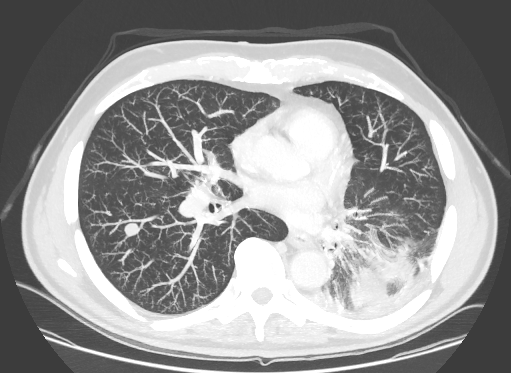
CT of the lungs, 11 mm axial MIP, lung window (level -600, width 1600 HU).
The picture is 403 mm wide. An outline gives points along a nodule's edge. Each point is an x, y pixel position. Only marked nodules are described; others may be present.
This projection shows a solid lung nodule of about 1.2 x 1.0 cm in the mid zone of the right lung. Outline: 130,224 125,228 125,232 129,236 134,236 138,233 140,229 136,225.